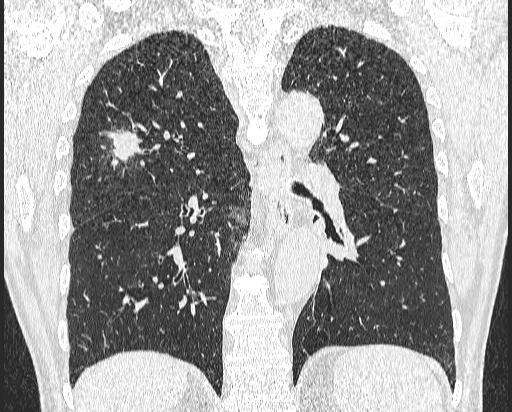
Chest CT, coronal reformatted image, lung window settings.
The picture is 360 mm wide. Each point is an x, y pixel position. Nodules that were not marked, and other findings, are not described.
On this image: There is a solid mass in the right upper lobe, measuring about 25 x 23 mm. It lies at (126, 143).